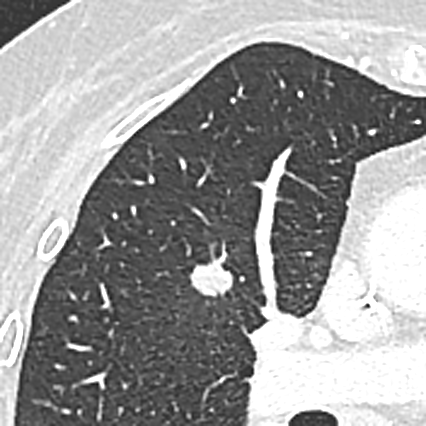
Thoracic CT, axial image, magnified, lung window.
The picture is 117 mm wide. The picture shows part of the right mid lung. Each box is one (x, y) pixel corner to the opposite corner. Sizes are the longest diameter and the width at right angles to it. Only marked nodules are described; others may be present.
{"findings": "A solid nodule is seen in the right mid lung, surrounded by aerated lung; it measures about 1.3 x 1.1 cm on this slice.", "appearance": "It is of uniform soft-tissue density and hides the vessels within it.", "position": "(189, 259) to (234, 297).", "impression": "Solid nodule in the right mid lung, 1.3 cm."}